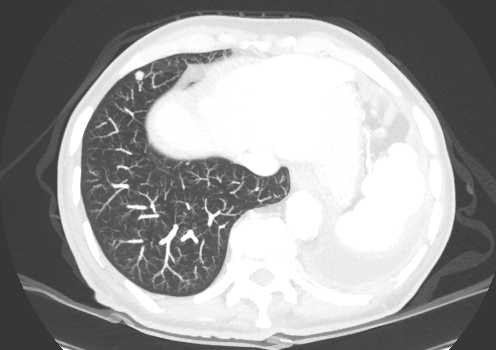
Chest CT, 11 mm axial MIP, lung window.
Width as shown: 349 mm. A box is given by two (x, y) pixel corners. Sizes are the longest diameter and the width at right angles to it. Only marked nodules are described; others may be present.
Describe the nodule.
A round solid pulmonary nodule is seen in the right lung, anterior; it measures about 7 mm on this projection.
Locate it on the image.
Its bounding box is (135, 71)-(144, 80).